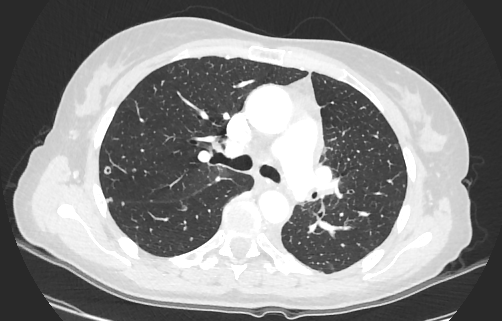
Thoracic CT with intravenous contrast, an overview slice, then enlarged views.
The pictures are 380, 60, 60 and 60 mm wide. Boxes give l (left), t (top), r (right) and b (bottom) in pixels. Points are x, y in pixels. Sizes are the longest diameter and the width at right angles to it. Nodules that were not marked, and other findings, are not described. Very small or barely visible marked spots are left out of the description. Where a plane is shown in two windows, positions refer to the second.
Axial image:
Six nodules are seen on this slice. (1) 8 x 6 mm lesion in the mid zone of the right lung, peripheral, within l=104, t=166, r=111, b=176. (2) 6 x 4 mm nodule in the right mid lung, in contact with the chest wall pleura, within l=106, t=197, r=113, b=202. (3) 3 mm nodule in the right mid zone, posterior, at (123, 204). (4) Nodule, 4 mm, in the mid zone of the right lung, away from the chest wall, at (134, 171). (5) Nodule, 4 mm, in the right mid zone, posteriorly, away from the chest wall, at (185, 227). (6) 4 mm nodule in the right mid zone, posteriorly, at (192, 239).
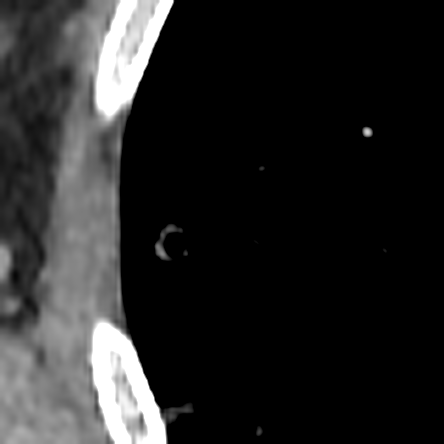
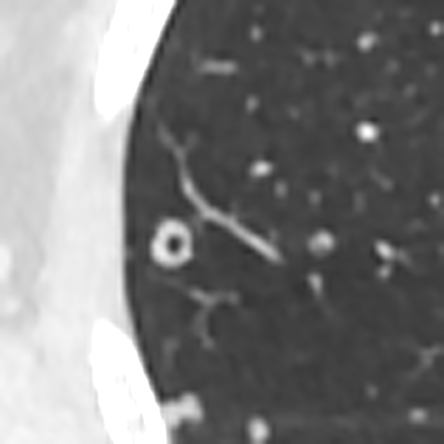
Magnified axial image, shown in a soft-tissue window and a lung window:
This slice shows at least three nodules. (1) 8 x 6 mm lesion in the right mid zone, close to the pleura, within l=152, t=219, r=196, b=278. (2) Nodule, 6 x 4 mm, in the right lung, within l=163, t=394, r=207, b=426. (3) Nodule, 4 mm, in the right lung, surrounded by aerated lung, within l=309, t=236, r=336, b=263.
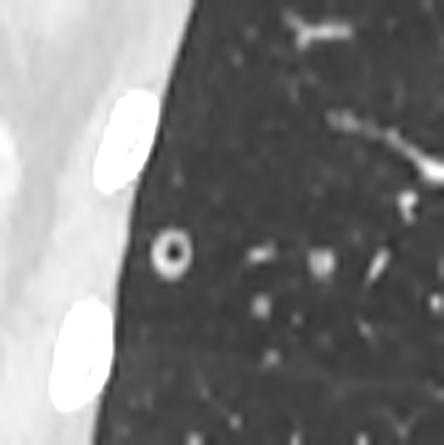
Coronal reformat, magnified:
Lesion in the mid zone of the right lung, about 7 mm. Its bounding box is l=152, t=232, r=196, b=277.
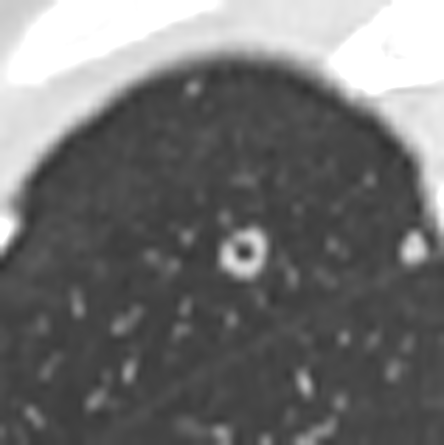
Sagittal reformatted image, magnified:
This plane shows two pulmonary nodules. (1) Lesion, 8 mm, in the right mid lung, within l=217, t=232, r=276, b=277. (2) Nodule, 3 mm, in the right lung, within l=403, t=241, r=427, b=258.
Conclusion: Multiple pulmonary nodules in the right lung.